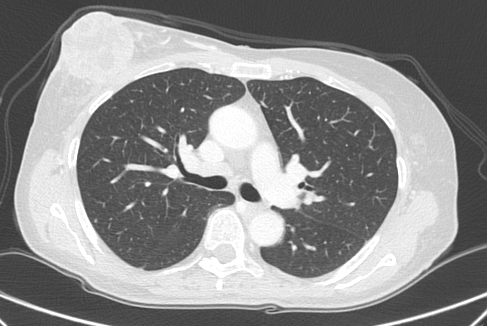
Thoracic CT, axial image, lung window settings.
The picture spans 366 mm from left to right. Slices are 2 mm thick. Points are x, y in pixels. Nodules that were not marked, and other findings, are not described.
A nodule is seen in the right mid zone, posterior, abutting the pleura; it measures about 4 mm on this slice. Location on the image: (96, 220).